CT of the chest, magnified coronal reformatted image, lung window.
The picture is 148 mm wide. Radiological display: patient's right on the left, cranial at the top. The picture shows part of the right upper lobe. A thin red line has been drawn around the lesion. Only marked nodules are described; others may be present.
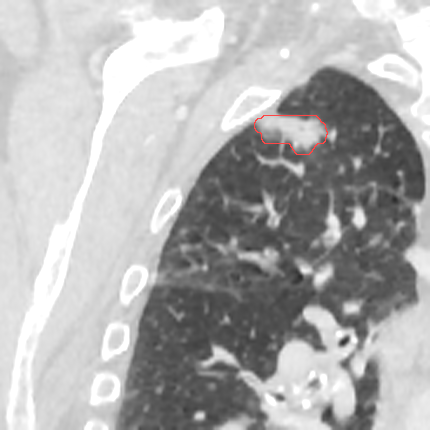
FINDINGS: A solid nodule is seen in the right upper lobe; it measures about 2.4 x 1.3 cm on this plane. It is dense throughout, with no ground-glass part.